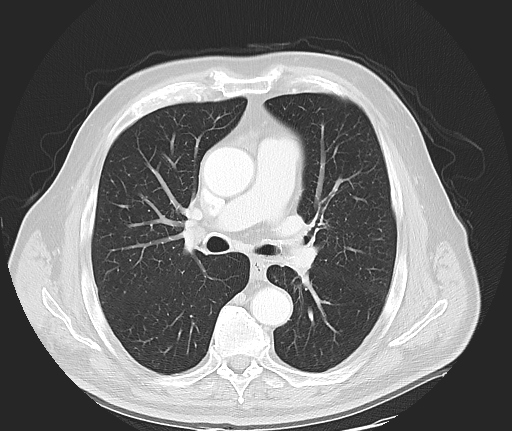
Chest CT, contrast-enhanced, four axial slices from top to bottom, lung window settings.
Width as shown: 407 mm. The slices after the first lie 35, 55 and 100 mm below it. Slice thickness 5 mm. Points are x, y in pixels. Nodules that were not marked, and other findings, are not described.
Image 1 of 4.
No nodule is recorded at this level.
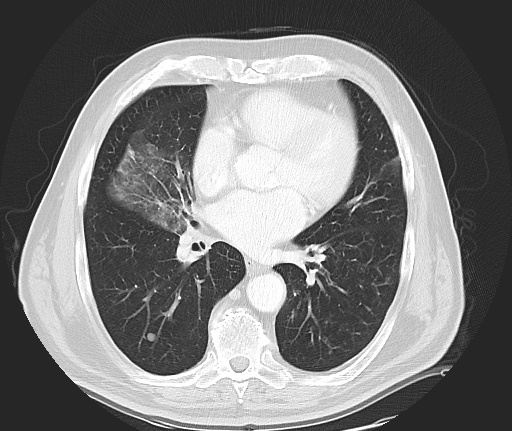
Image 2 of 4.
This slice shows a rounded pulmonary nodule of about 0.7 x 0.7 cm in the right lung, posteriorly, surrounded by aerated lung. Position: (151, 337).
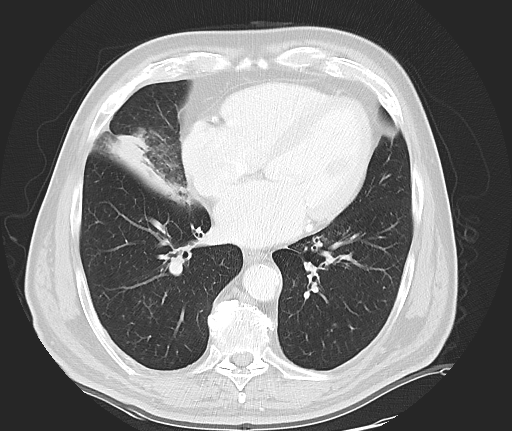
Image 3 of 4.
No nodule is marked on this slice.
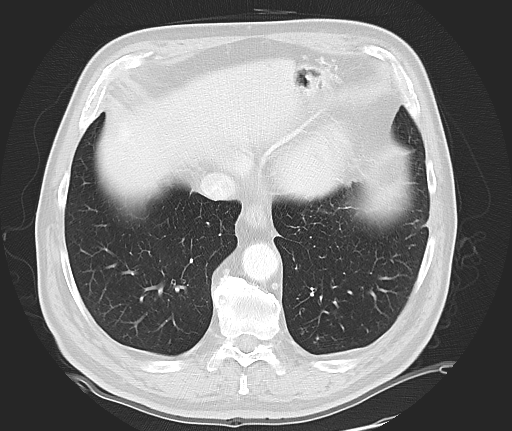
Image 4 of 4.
No nodule is recorded at this level.
IMPRESSION: Pulmonary nodule in the right lung, up to 0.7 cm on these images.